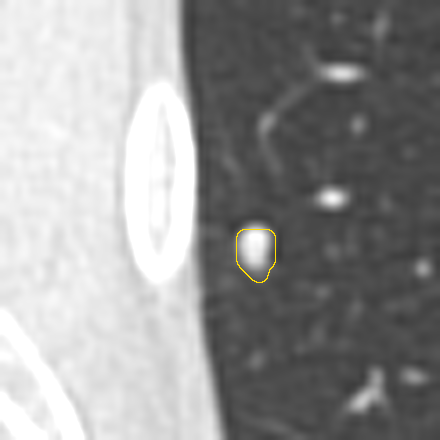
Thoracic CT, enlarged axial slice, lung window.
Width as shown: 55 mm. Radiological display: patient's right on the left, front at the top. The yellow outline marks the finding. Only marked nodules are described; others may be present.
On this image: A nodule is seen in the lung, subpleural; it measures about 6 mm on this slice.